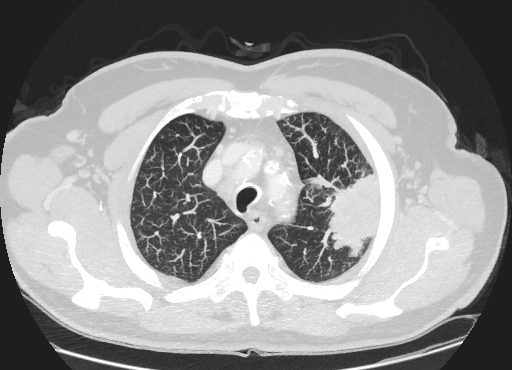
Thoracic CT with intravenous contrast, 9 mm axial MIP, lung window.
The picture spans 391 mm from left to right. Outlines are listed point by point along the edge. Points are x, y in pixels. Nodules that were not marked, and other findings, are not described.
FINDINGS: This projection shows a solid mass of about 73 x 43 mm in the left upper lung. Its edge follows (376, 165) (371, 173) (365, 171) (335, 193) (329, 208) (333, 247) (337, 251) (347, 246) (351, 257) (360, 256) (363, 244) (382, 226) (387, 196).
IMPRESSION: 73 mm solid mass in the left upper lung.